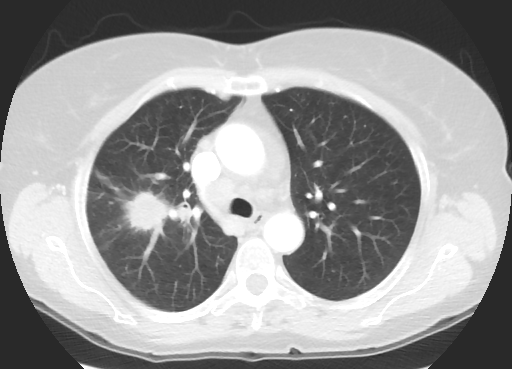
Thoracic CT, axial image through the upper lungs, lung window.
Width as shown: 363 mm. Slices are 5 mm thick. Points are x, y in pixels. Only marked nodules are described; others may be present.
FINDINGS: This slice shows a solid mass of about 3.1 x 2.7 cm in the right upper zone. It is of uniform soft-tissue density and hides the vessels within it. Position: (146, 212).